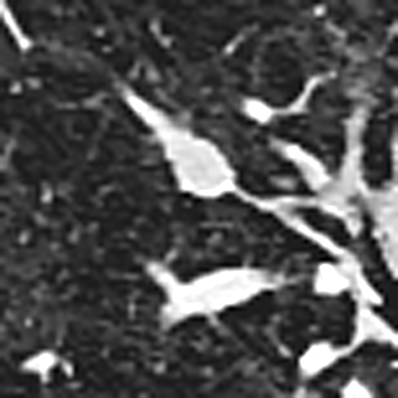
Chest CT, series of three magnified axial images, cranial to caudal, lung window settings.
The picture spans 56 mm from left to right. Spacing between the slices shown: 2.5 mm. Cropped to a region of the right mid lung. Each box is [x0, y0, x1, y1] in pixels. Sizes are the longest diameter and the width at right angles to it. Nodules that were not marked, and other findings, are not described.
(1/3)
There is an oval solid nodule in the mid zone of the right lung, away from the chest wall, measuring about 13 x 8 mm. It is of uniform soft-tissue density and hides the vessels within it. Its bounding box is [162, 129, 237, 195].
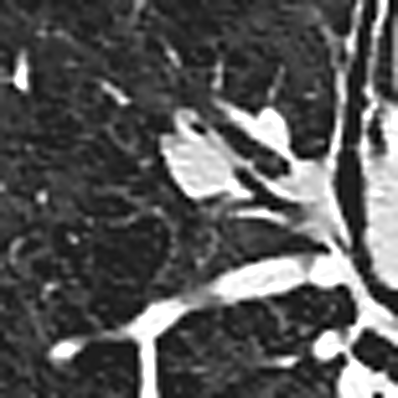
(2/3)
Oval solid nodule in the right mid lung, surrounded by aerated lung, about 14 x 8 mm. Position: [160, 134, 242, 201].
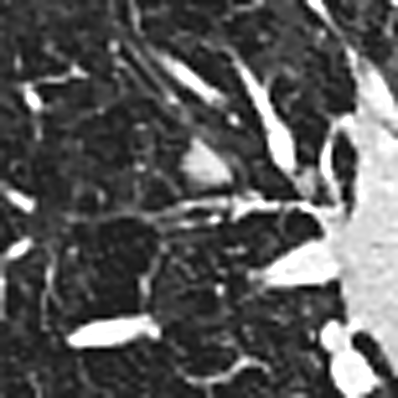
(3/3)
There is a solid nodule in the right mid lung, measuring about 8 x 6 mm. Its bounding box is [181, 140, 235, 190].
IMPRESSION: Solid nodule in the mid zone of the right lung. It has a volume of about 490 mm³ and a craniocaudal extent of 9 mm.